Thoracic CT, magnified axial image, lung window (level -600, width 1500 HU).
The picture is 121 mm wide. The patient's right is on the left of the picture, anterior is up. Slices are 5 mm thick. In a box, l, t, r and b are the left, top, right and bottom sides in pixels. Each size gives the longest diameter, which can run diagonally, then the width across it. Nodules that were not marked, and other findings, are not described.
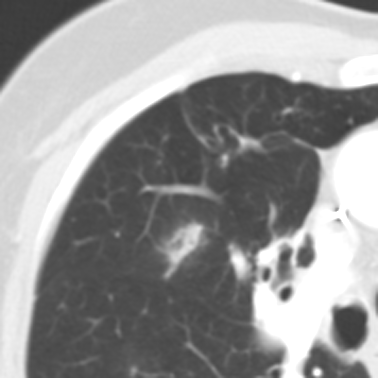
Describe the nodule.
This slice shows a nodule of about 17 by 10 mm in the lung.
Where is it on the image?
Its bounding box is l=166, t=221, r=207, b=262.